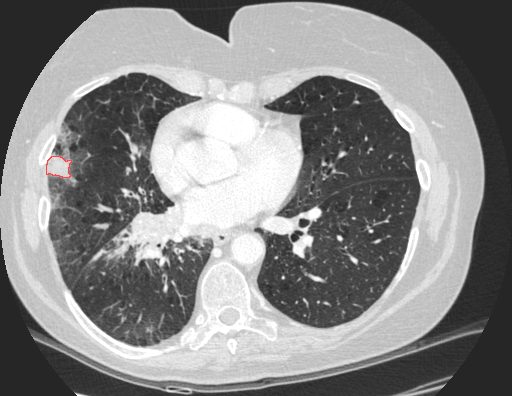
CT of the chest, axial image, lung window settings.
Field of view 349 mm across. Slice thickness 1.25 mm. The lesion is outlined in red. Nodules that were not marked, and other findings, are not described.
On this image: There is a solid nodule in the right lung, in contact with the chest wall pleura, measuring about 18 x 17 mm. It is dense throughout, with no ground-glass part.
Summary: 18 mm solid nodule in the right lung.